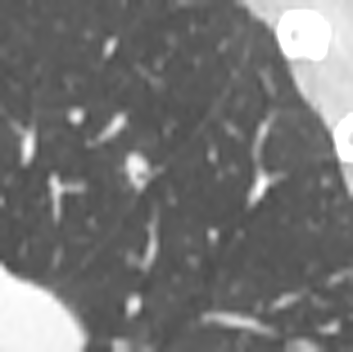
CT of the lungs, sagittal reformatted image, magnified, lung window.
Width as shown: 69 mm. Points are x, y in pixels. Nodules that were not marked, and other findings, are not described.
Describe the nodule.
An ovoid nodule is seen in the lung; it measures about 0.8 x 0.6 cm on this plane.
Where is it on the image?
It lies at (140, 170).